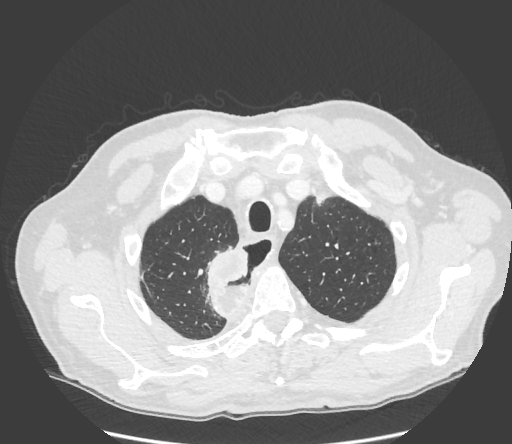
CT of the lungs, series of five axial images, cranial to caudal, lung window (level -600, width 1600 HU).
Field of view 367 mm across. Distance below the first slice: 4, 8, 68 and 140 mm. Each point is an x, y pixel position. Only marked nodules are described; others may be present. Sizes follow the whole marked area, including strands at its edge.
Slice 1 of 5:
This slice shows an irregular nodule or cluster of touching nodules of about 0.9 x 0.7 cm in the upper zone of the left lung, anterior. It is larger on the slices below. Position: (321, 200).
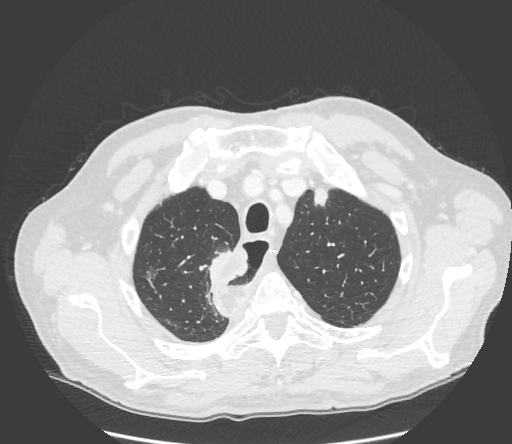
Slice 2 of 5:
There is a solid lung nodule in the left upper lung, anterior, abutting the pleura, measuring about 1.5 x 1.2 cm. It lies at (322, 196).
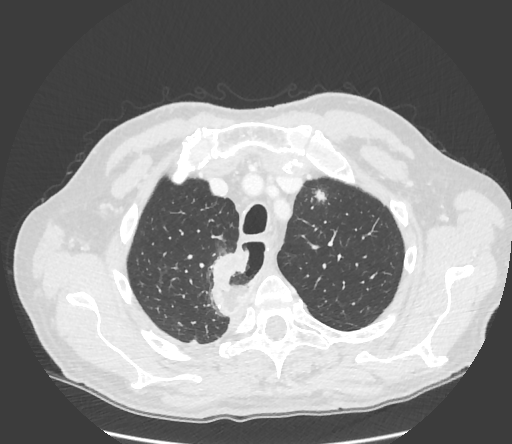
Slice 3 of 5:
This slice shows a solid lung nodule of about 1.0 x 0.8 cm in the left upper lung, anteriorly. Location on the image: (320, 194).
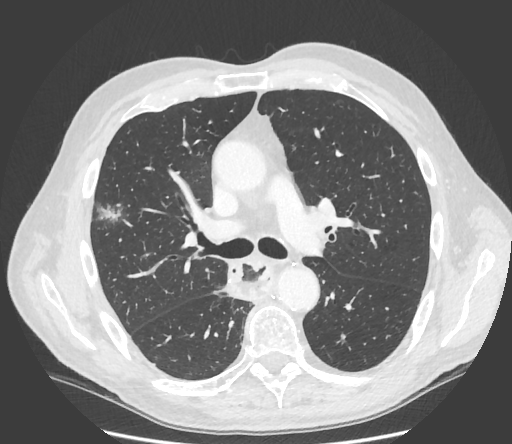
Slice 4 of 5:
There is an irregular nodule or cluster of touching nodules in the right mid lung, peripheral, measuring about 1.9 x 1.4 cm. A solid component lies within ground-glass opacity. Location on the image: (109, 213).
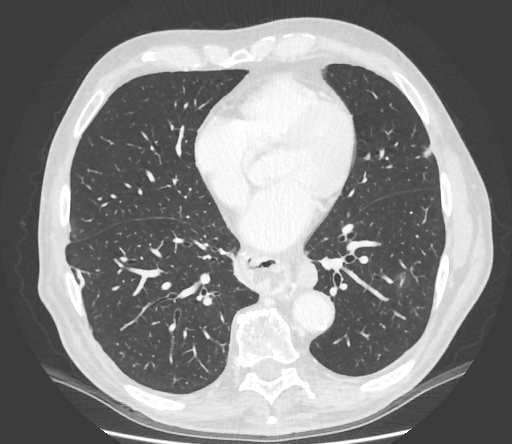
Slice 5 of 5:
There is a cluster of touching nodules or irregular nodule in the left lower zone, anterior, abutting the pleura, measuring about 1.1 x 0.7 cm. Location on the image: (427, 153).
Summary: Multiple pulmonary nodules in both lungs.